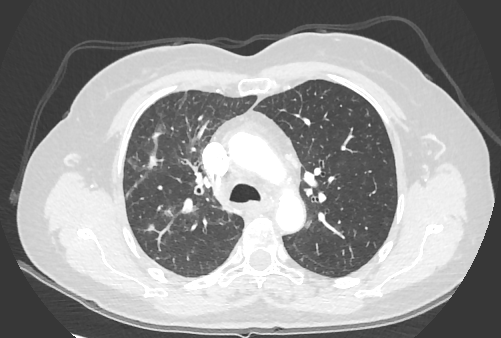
CT of the chest, whole-chest slice followed by magnified views.
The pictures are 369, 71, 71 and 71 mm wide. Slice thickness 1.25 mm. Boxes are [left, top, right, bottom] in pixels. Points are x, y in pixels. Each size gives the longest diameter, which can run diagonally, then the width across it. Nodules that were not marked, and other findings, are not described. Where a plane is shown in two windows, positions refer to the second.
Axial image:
There are three pulmonary nodules on this slice. (1) Nodule, 0.5 x 0.4 cm, in the right upper zone, posterior, at (151, 228). (2) 0.7 x 0.6 cm solid lesion in the right upper zone, within [150, 158, 157, 166]. (3) 0.5 x 0.4 cm nodule in the right upper lung, surrounded by aerated lung, within [166, 211, 172, 217].
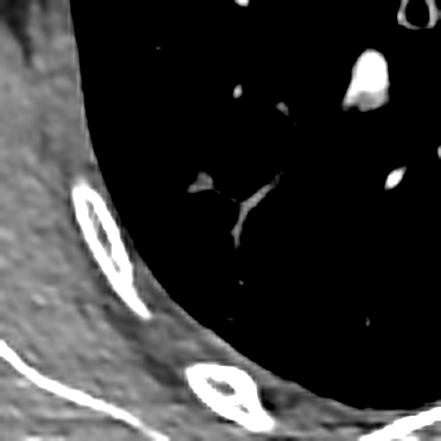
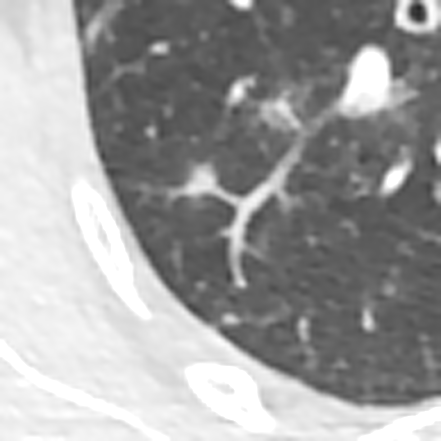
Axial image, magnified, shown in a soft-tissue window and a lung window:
There are two pulmonary nodules on this slice. (1) 0.5 x 0.4 cm nodule, within [191, 168, 217, 194]. (2) Nodule, 0.5 x 0.4 cm, surrounded by aerated lung, within [269, 106, 297, 135].
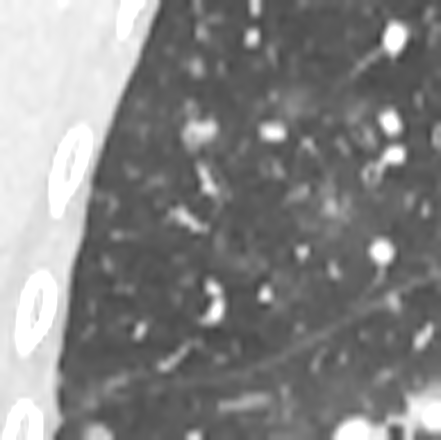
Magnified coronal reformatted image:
There is a nodule in the lung, measuring about 0.4 x 0.4 cm. Its bounding box is [191, 124, 214, 146].
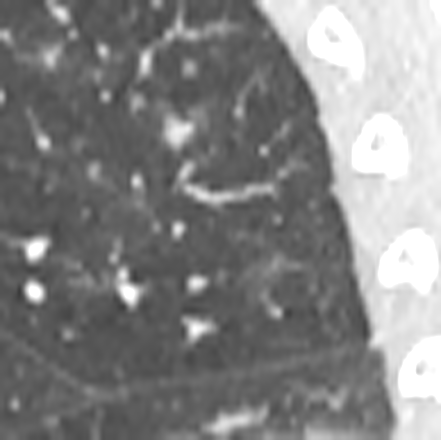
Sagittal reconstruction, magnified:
Nodule in the lung, about 0.4 x 0.4 cm. It lies within [169, 124, 191, 146].
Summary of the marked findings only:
These slices show three nodules in the right lung.